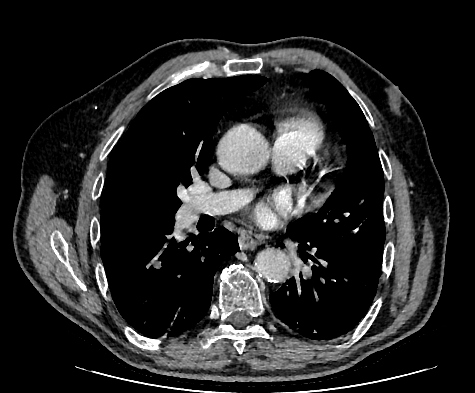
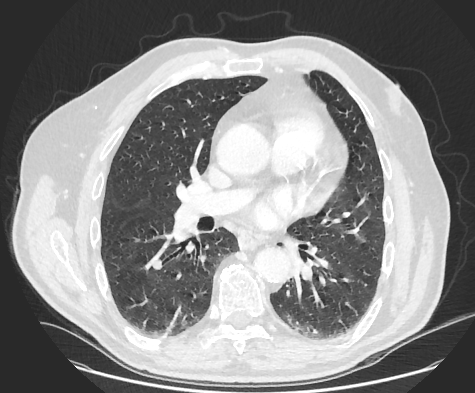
Chest CT, contrast-enhanced, axial slice, shown in a soft-tissue window and a lung window.
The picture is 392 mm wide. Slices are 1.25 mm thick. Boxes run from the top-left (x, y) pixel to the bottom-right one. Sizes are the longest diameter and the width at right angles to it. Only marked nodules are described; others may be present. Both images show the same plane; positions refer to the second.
On this image: This slice shows a solid nodule of about 8 by 6 mm in the right lung, posterior, surrounded by aerated lung. Its bounding box is (153, 262) to (161, 269).
Conclusion: 8 mm solid nodule in the right lung.